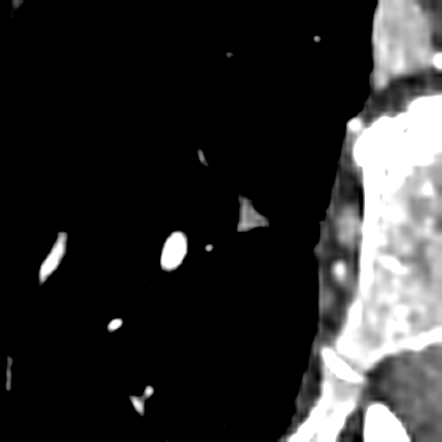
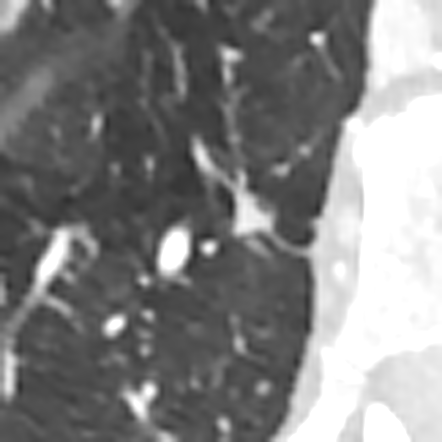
Chest CT, one lung nodule in several planes.
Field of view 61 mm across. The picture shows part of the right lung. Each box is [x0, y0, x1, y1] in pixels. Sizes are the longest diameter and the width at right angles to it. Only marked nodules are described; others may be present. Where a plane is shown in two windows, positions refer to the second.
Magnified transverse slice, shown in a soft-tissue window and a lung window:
This slice shows a solid lung nodule of about 7 mm in the right lung. Location on the image: [235, 186, 277, 239].
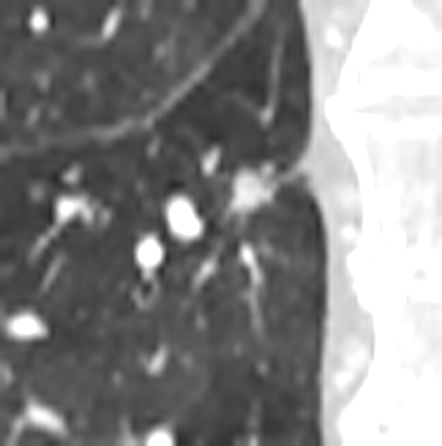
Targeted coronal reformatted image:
This plane shows a solid lung nodule of about 6 mm in the right lung. It lies within [236, 173, 276, 208].
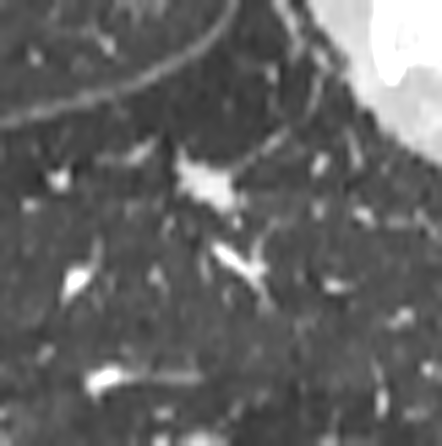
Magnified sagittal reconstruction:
A solid lung nodule is seen in the right lung; it measures about 8 by 6 mm on this plane. It lies within [189, 173, 238, 208].
Conclusion: Solid lung nodule in the right lung. It is 7 mm at its widest and spans 5 mm craniocaudally.